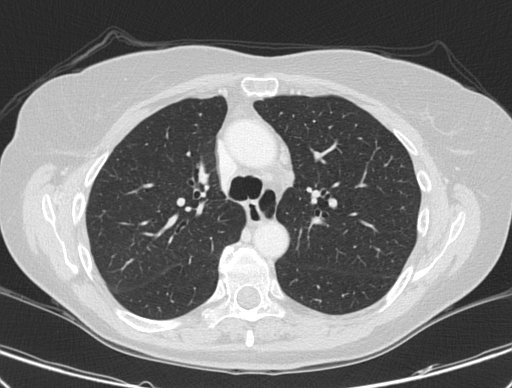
CT of the lungs, series of five axial images, cranial to caudal, lung window.
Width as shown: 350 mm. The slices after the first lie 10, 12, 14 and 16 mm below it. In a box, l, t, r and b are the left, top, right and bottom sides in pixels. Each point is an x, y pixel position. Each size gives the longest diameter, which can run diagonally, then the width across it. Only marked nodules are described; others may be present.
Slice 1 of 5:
No nodule is marked on this slice.
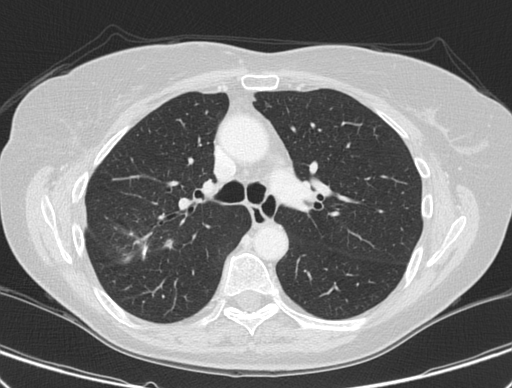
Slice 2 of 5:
There is a solid nodule in the right mid lung, surrounded by aerated lung, measuring about 9 by 7 mm. It lies within l=164, t=239, r=173, b=248.
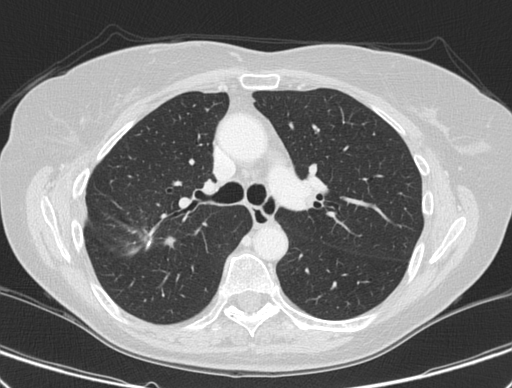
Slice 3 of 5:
There is a solid nodule in the mid zone of the right lung, away from the chest wall, measuring about 9 mm. Location on the image: l=164, t=237, r=176, b=248.
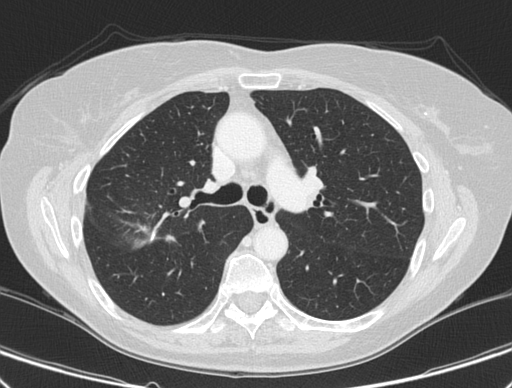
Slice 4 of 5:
This slice shows a solid nodule of about 7 by 5 mm in the right mid zone. Its bounding box is l=166, t=236, r=175, b=242.
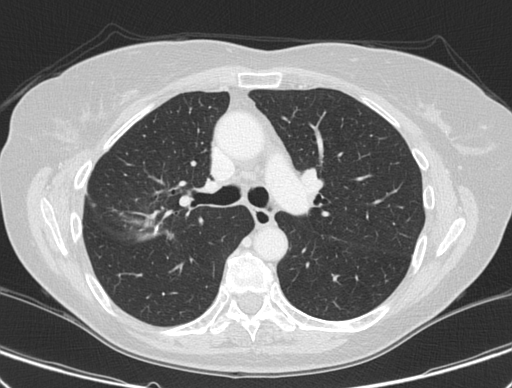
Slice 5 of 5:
This slice shows three pulmonary nodules. (1) 4 mm nodule in the mid zone of the right lung, peripheral, at (92, 204). (2) 9 by 7 mm solid nodule in the right mid lung, within l=144, t=219, r=154, b=228. (3) 9 by 5 mm solid nodule in the right mid zone, within l=165, t=229, r=174, b=240.
Impression: These slices show multiple nodules in the right lung.